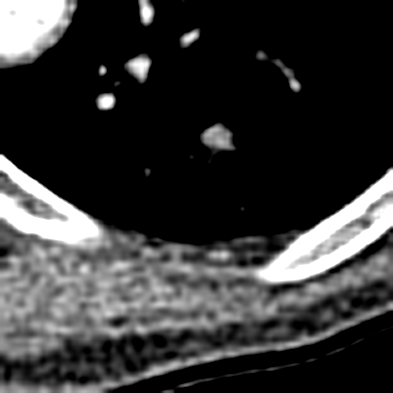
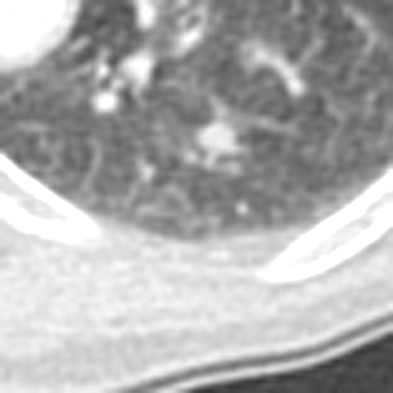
Thoracic CT, magnified axial image, mediastinal window, then lung window.
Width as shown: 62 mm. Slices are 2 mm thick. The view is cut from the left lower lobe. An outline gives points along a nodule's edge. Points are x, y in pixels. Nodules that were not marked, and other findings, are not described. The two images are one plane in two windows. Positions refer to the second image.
Solid pulmonary nodule in the left lower lobe, about 7 x 5 mm. Its edge follows 230,122 208,127 197,138 209,155 230,154 241,141.